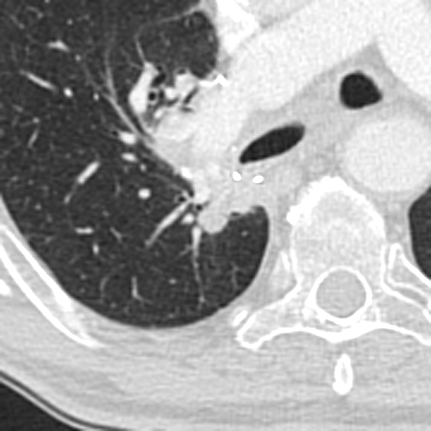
CT of the lungs, series of seven enlarged axial images, cranial to caudal, lung window.
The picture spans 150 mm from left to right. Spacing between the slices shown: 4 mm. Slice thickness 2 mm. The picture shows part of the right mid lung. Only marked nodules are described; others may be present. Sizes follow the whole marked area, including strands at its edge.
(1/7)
A solid nodule is seen in the right mid zone; it measures about 18 by 10 mm on this slice.
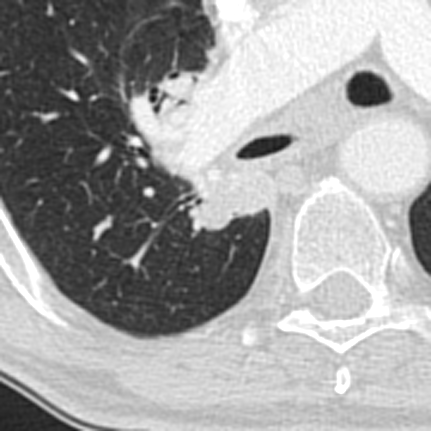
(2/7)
At this level it is about 30 by 21 mm.
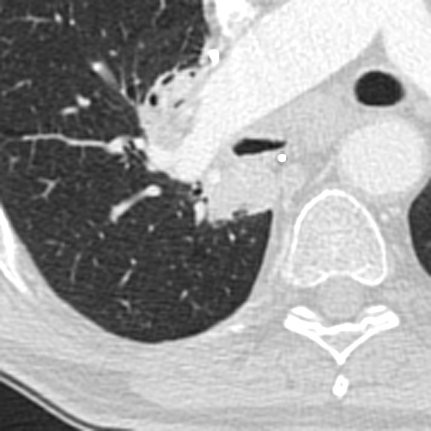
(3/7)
It measures about 32 by 20 mm on this slice. It is of uniform soft-tissue density and hides the vessels within it.
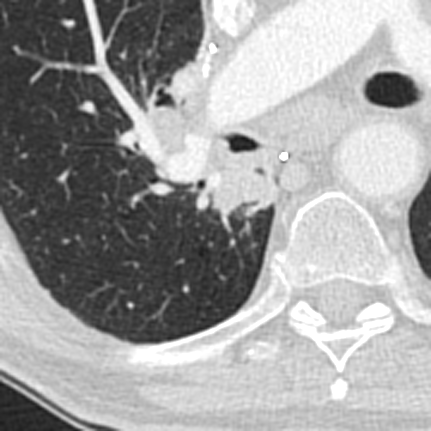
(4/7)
At this level it is about 24 by 19 mm.
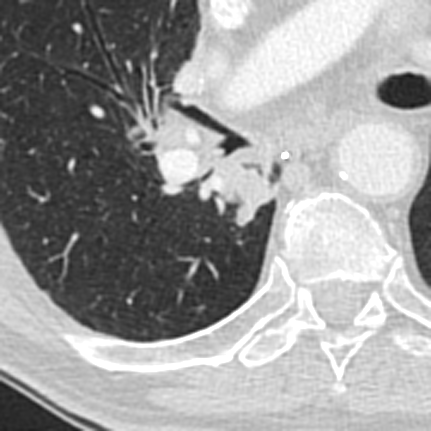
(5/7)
The nodule measures about 21 by 18 mm here.
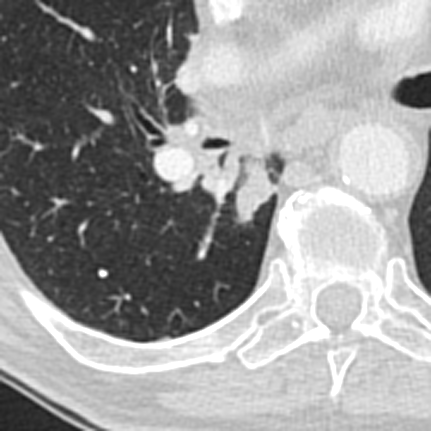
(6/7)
About 21 by 12 mm here.
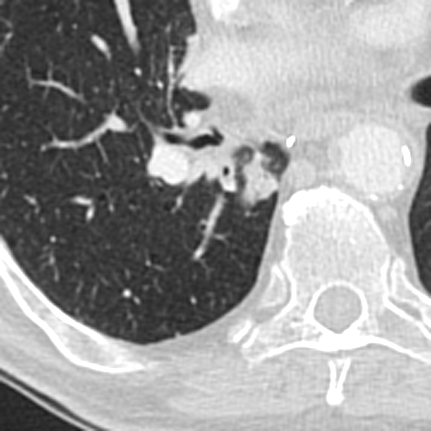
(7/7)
At this level it is about 16 by 13 mm.
IMPRESSION: Solid nodule in the right mid lung, up to 32 mm on these images.